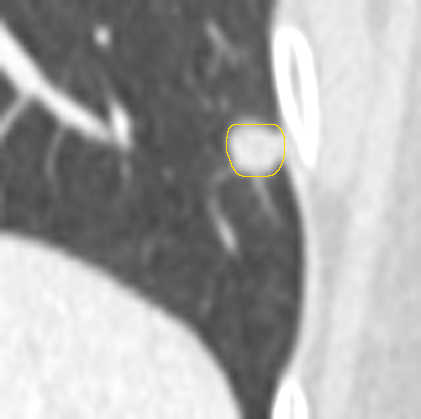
Chest CT, coronal reformatted image, magnified, lung window.
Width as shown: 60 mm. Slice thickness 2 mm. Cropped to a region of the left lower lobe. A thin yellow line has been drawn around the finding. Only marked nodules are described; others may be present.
On this image: There is a solid nodule in the left lower lobe, measuring about 9 mm.